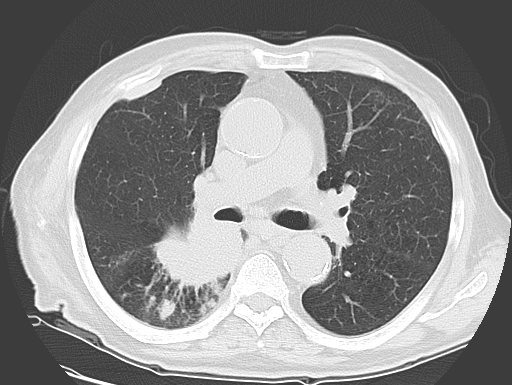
Chest CT, whole-chest slice followed by magnified views.
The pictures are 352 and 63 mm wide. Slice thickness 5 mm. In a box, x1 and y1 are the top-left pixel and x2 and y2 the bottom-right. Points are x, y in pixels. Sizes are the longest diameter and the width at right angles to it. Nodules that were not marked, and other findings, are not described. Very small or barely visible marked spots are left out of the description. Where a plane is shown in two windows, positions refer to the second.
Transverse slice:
There are six pulmonary lesions on this slice. (1) 9 x 5 mm nodule in the mid zone of the right lung, posterior, peripheral, within x1=148 y1=296 x2=156 y2=307. (2) Solid nodule, 16 x 11 mm, in the mid zone of the right lung, posterior, close to the pleura, within x1=157 y1=300 x2=175 y2=320. (3) 3 mm nodule in the right mid zone, posterior, peripheral, at (184, 311). (4) Solid mass, 61 x 52 mm, in the mid zone of the right lung, abutting the mediastinal or hilar structures, within x1=158 y1=216 x2=243 y2=291. (5) 7 x 4 mm solid nodule in the right mid lung, posterior, within x1=200 y1=303 x2=206 y2=312. (6) Lesion, 7 mm, in the mid zone of the right lung, posteriorly, within x1=207 y1=298 x2=217 y2=307.
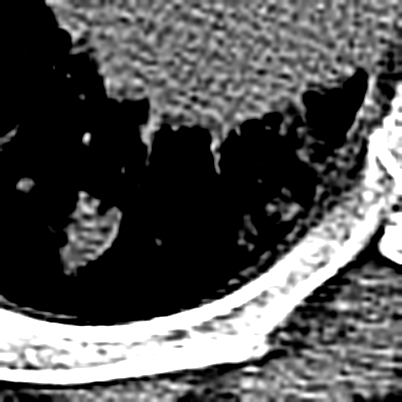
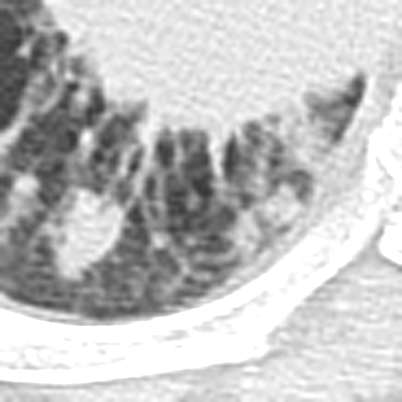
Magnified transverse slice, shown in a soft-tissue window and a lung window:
At least five nodules are seen on this slice. (1) Nodule, 9 x 5 mm, subpleural, within x1=4 y1=175 x2=43 y2=226. (2) 16 x 11 mm solid nodule, subpleural, within x1=44 y1=192 x2=126 y2=283. (3) 3 mm nodule, peripheral, within x1=153 y1=232 x2=174 y2=252. (4) 7 x 4 mm solid nodule, within x1=232 y1=207 x2=261 y2=248. (5) 7 mm lesion, within x1=262 y1=185 x2=309 y2=226.
Conclusion: These slices show multiple lesions in the right lung.